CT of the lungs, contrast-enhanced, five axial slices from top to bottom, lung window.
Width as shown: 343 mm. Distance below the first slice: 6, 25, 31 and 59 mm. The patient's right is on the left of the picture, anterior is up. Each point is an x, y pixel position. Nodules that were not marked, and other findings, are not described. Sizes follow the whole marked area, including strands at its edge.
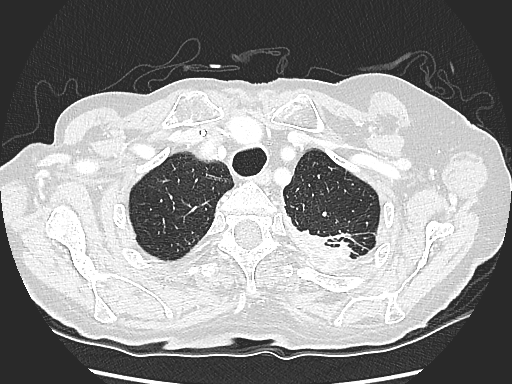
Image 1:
There is a solid lung mass in the left upper zone, posterior, measuring about 6.5 x 2.8 cm. Location on the image: (323, 257).
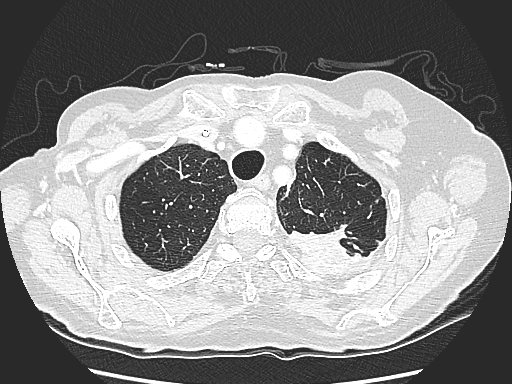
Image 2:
At this level it is about 5.9 x 3.5 cm. It is of uniform soft-tissue density and hides the vessels within it. Location on the image: (322, 254).
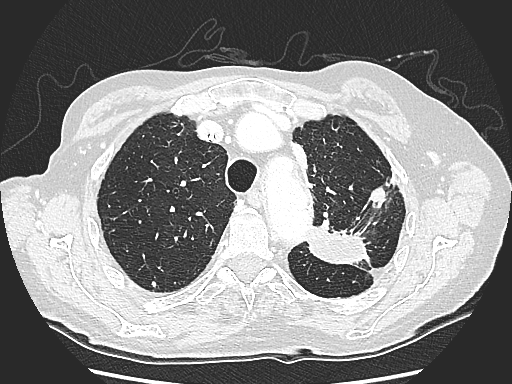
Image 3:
The lung mass measures about 4.6 x 2.6 cm here. Position: (341, 250).
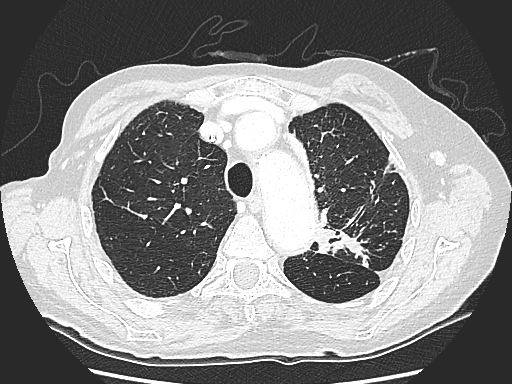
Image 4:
The lung mass measures about 4.4 x 2.1 cm here. Location on the image: (323, 236).
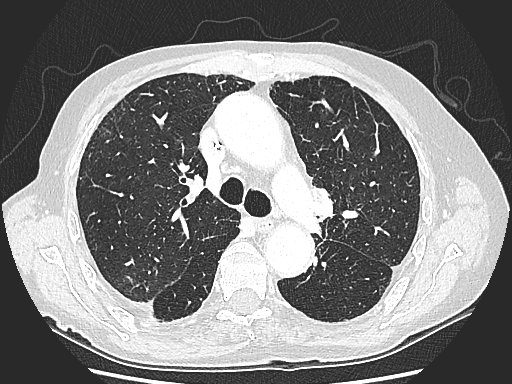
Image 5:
No marked nodule on this slice.
Summary: Solid lung mass in the left upper zone, up to 6.5 cm on these images.